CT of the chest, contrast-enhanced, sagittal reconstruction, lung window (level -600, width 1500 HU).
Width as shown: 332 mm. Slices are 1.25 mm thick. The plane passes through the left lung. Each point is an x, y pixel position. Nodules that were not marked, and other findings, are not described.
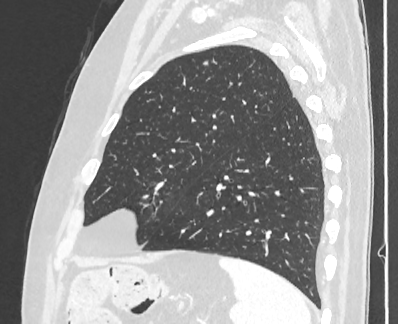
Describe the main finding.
A pulmonary nodule is seen in the left upper lobe; it measures about 6 mm on this plane.
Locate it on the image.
It lies at (206, 63).